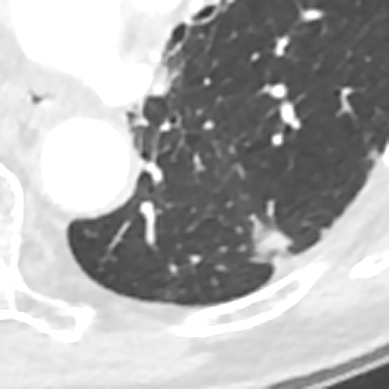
Chest CT, seven enlarged axial slices from top to bottom, lung window settings.
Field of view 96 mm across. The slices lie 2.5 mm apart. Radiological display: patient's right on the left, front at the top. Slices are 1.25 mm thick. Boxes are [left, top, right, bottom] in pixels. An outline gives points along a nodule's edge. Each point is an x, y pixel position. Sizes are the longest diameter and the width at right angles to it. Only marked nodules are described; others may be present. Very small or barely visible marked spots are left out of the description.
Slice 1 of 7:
There are two pulmonary nodules on this slice. (1) 1.2 x 1.1 cm solid nodule, subpleural, outline 257,218 249,261 263,265 275,254 286,251 293,240. (2) Nodule, 0.3 x 0.3 cm, within [367, 151, 377, 161].
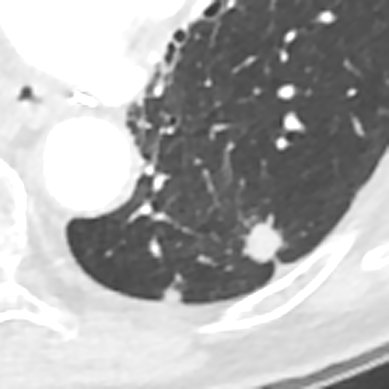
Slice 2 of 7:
This slice shows two pulmonary nodules. (1) Nodule, 0.6 x 0.4 cm, in contact with the chest wall pleura, within [162, 288, 184, 304]. (2) 1.2 x 1.0 cm solid nodule, subpleural, outline 268,218 249,231 242,251 261,267 282,246.
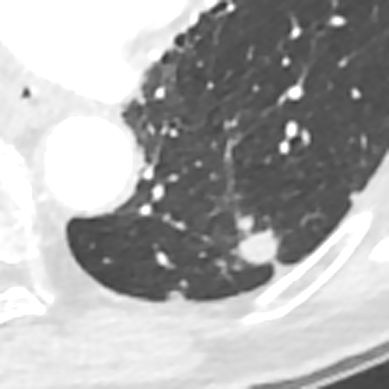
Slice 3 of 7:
At least two nodules are seen on this slice. (1) Nodule, 0.4 x 0.3 cm, within [169, 292, 185, 301]. (2) 1.3 x 1.2 cm irregular nodule or cluster of touching nodules, close to the pleura, outline 238,222 241,238 232,248 231,256 256,265 271,261 279,249 276,233 269,230 253,234 256,219 253,216.
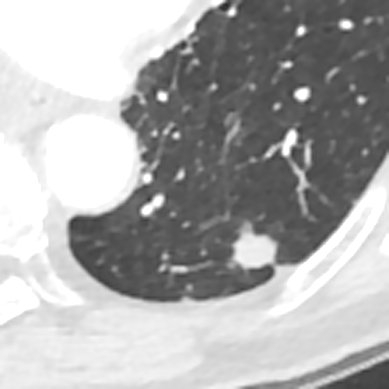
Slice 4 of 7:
There is a solid nodule in the lung, subpleural, measuring about 1.5 x 1.2 cm. It is of uniform soft-tissue density and hides the vessels within it. Its outline runs through 243,225 227,269 259,270 272,265 279,255 279,242 260,237 250,224.
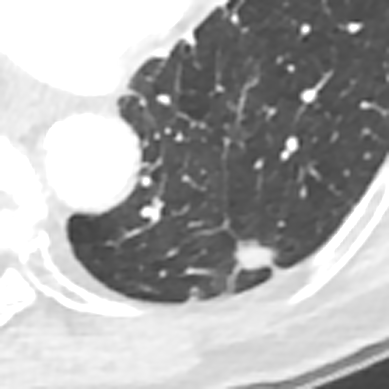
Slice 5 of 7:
This slice shows two pulmonary nodules. (1) 0.5 x 0.4 cm nodule, abutting the pleura, within [186, 284, 203, 301]. (2) 1.2 x 0.9 cm solid nodule, outline 232,257 239,271 250,276 258,268 267,270 279,253 259,241 244,241.
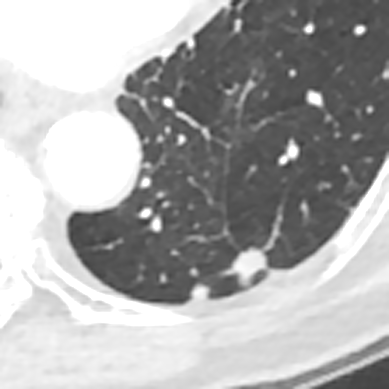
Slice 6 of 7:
Two nodules are seen on this slice. (1) Nodule, 0.6 x 0.4 cm, against the costal pleura, within [190, 285, 212, 298]. (2) 1.2 x 1.0 cm solid nodule, outline 261,249 243,250 227,272 245,290 253,284 258,271 270,267 270,258.
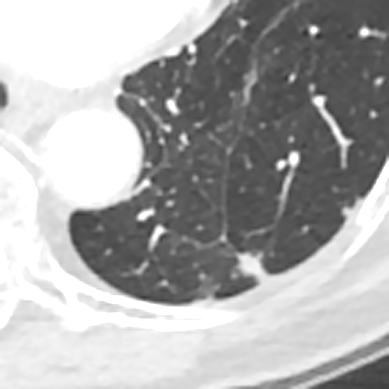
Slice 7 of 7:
This slice shows two pulmonary nodules. (1) 0.9 x 0.8 cm solid nodule, outline 241,255 238,269 258,284 270,278 259,260 263,252. (2) Nodule, 0.3 x 0.2 cm, abutting the pleura, within [344, 207, 352, 217].
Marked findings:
Multiple pulmonary nodules.